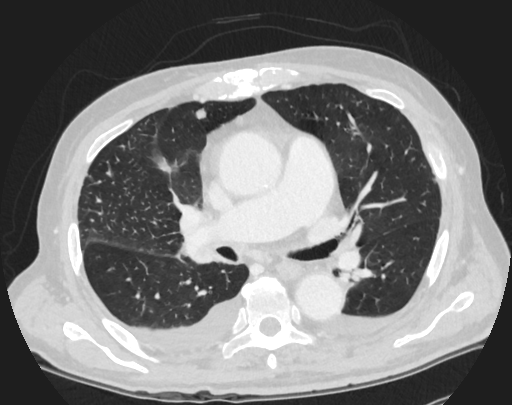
CT of the chest, axial slice, lung window.
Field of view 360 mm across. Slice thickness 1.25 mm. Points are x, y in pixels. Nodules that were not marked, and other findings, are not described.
A solid nodule is seen in the right lung, anteriorly; it measures about 7 mm on this slice. Position: (201, 114).